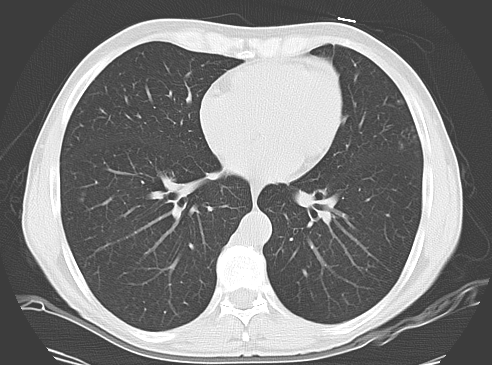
CT of the lungs, non-contrast, series of seven axial images, cranial to caudal, lung window settings.
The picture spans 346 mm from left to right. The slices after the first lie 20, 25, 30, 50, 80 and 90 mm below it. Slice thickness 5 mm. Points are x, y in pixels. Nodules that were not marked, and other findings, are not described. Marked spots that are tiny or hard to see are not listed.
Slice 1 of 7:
At least two nodules are seen on this slice. (1) 0.7 x 0.6 cm nodule in the left lower lung, anterior, against the costal pleura, at (398, 101). (2) 0.5 x 0.4 cm nodule in the left lower lung, at (401, 146).
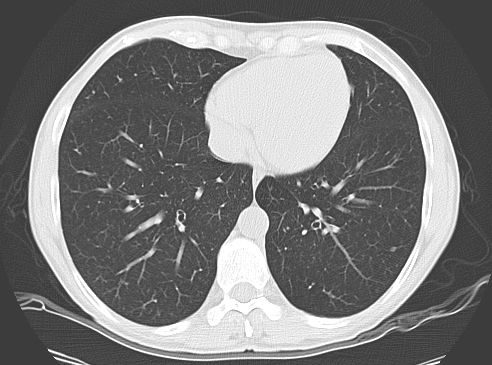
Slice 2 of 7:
This slice shows a nodule of about 0.5 x 0.4 cm in the lower zone of the left lung, posteriorly, close to the pleura. Distance to the pleura is about 9 mm. Position: (394, 249).
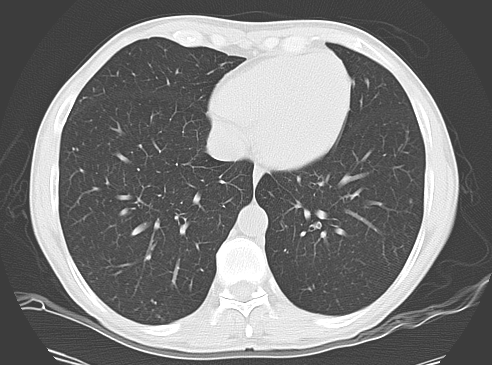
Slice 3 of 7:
A nodule is seen in the lower zone of the left lung, subpleural; it measures about 0.4 x 0.3 cm on this slice. Position: (411, 200).
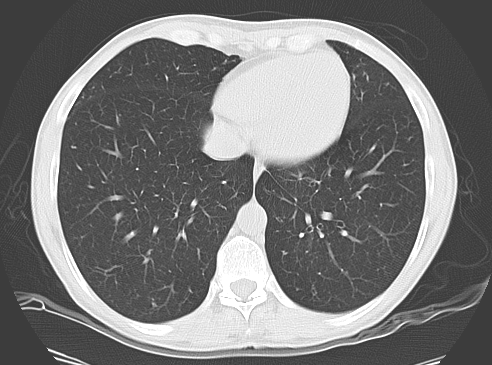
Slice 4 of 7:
There is a nodule in the right lower zone, posterior, measuring about 0.6 x 0.4 cm. Location on the image: (154, 305).
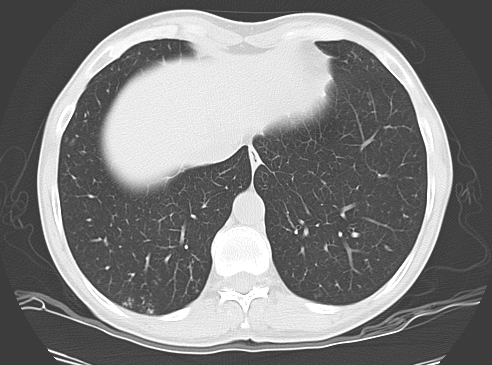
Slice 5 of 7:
This slice shows at least five nodules. (1) Nodule, 0.5 x 0.3 cm, in the right basal zone, subpleural, at (66, 140). (2) 0.7 x 0.4 cm nodule in the right basal zone, close to the pleura, at (73, 141). (3) 1.0 x 0.7 cm cluster of touching nodules or irregular nodule in the right basal zone, posterior, abutting the pleura, at (130, 300). (4) Irregular nodule or cluster of touching nodules, 1.4 x 0.9 cm, in the right basal zone, posteriorly, abutting the pleura, at (149, 311). (5) Irregular nodule or cluster of touching nodules, 0.3 x 0.2 cm, in the right basal lung, posterior, at (193, 288).
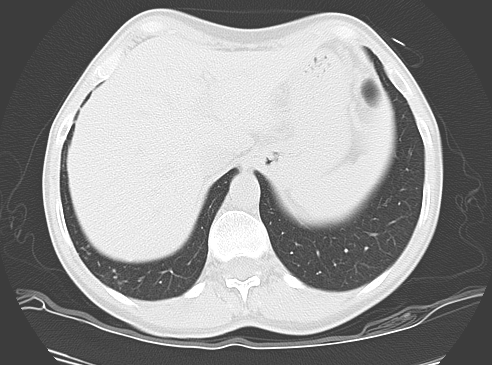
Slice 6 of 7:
There is a nodule in the basal zone of the right lung, posteriorly, measuring about 0.5 x 0.4 cm. Position: (119, 283).
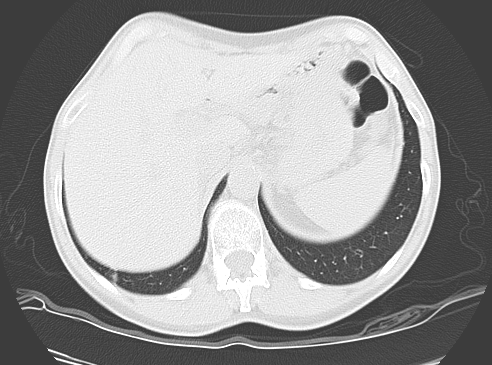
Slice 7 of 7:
This slice shows a nodule of about 0.8 x 0.6 cm in the basal zone of the right lung, posteriorly. It lies at (115, 277).
Summary: Multiple pulmonary nodules in both lungs.